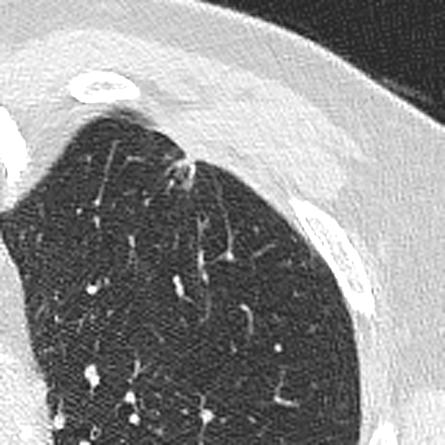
Chest CT, eight enlarged axial slices from top to bottom, lung window (level -550, width 1400 HU).
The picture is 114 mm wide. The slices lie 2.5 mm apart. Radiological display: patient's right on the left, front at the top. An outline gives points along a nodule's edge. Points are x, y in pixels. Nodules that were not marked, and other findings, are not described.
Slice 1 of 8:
Solid nodule in the lung, about 8 mm. This slice passes near its upper edge. Its outline runs through 188,154 185,159 174,162 170,170 175,175 185,175 187,182 193,183 197,179 197,164.
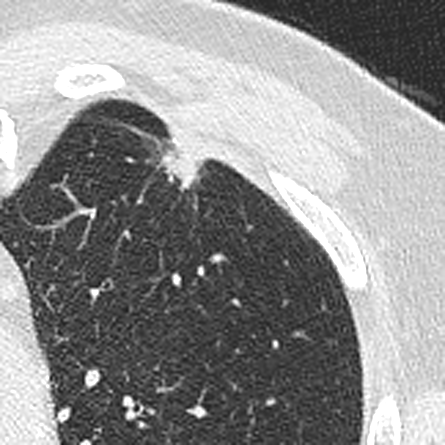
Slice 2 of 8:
This slice shows a solid nodule of about 14 x 10 mm in the lung. It is larger on the slices below. Its edge follows 163,140 157,146 162,173 169,184 188,188 199,174 199,162 181,144.
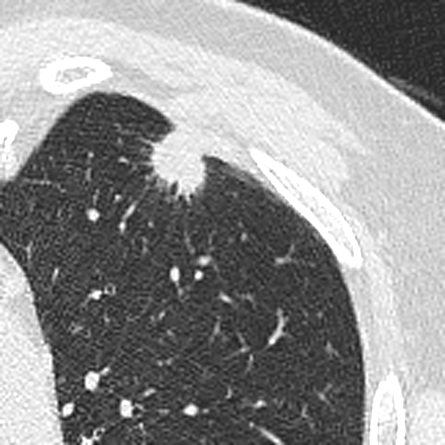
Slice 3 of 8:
A solid nodule is seen in the lung, in contact with the chest wall pleura; it measures about 20 x 15 mm on this slice. Its outline runs through 166,129 150,143 153,149 151,171 188,202 205,185 208,170 205,144 176,129.
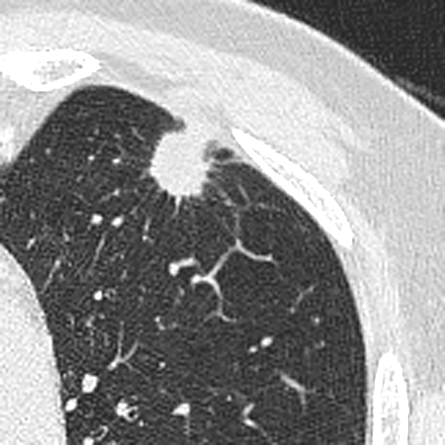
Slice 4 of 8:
There is a solid nodule in the lung, abutting the pleura, measuring about 20 x 19 mm. It is dense throughout, with no ground-glass part. Its outline runs through 187,124 165,138 148,167 175,197 200,197 216,165 211,146 223,141 199,124.
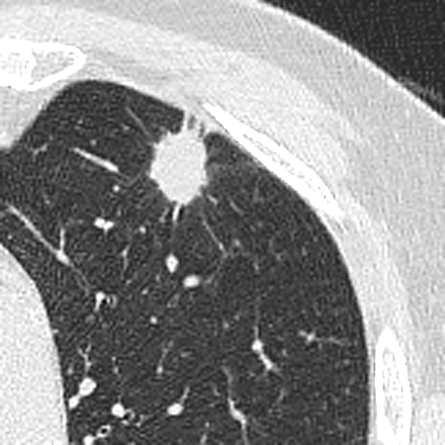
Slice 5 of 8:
There is a solid nodule in the lung, in contact with the chest wall pleura, measuring about 25 x 16 mm. Its edge follows 191,111 183,131 171,132 155,145 154,168 149,174 157,188 180,208 202,199 202,189 208,184 202,139 210,136 213,130 207,124 194,121.
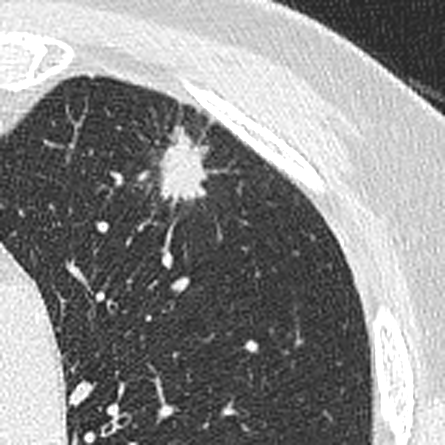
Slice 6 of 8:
There is a solid nodule in the lung, measuring about 21 x 16 mm. Its outline runs through 175,126 168,132 170,147 162,161 165,177 162,195 169,202 207,199 208,191 202,183 210,177 205,154 208,148 198,144 201,135.
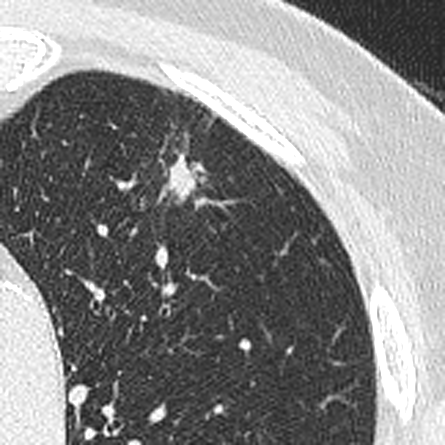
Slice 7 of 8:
A solid nodule is seen in the lung; it measures about 14 x 12 mm on this slice. This slice passes near its lower edge. Its outline runs through 174,154 168,163 170,185 166,191 184,208 195,192 208,184 208,169 182,154.
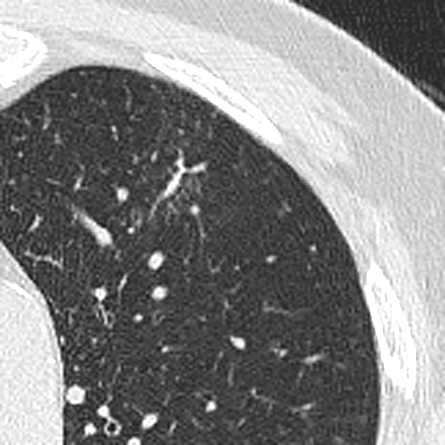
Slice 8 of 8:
There is a solid nodule in the lung, measuring about 13 x 8 mm. It is larger on the slices above. Its outline runs through 208,164 190,168 183,160 175,159 168,196 179,197 196,172 207,172.
IMPRESSION: Solid nodule in the lung. It has a volume of about 3 mL and a craniocaudal extent of 19 mm.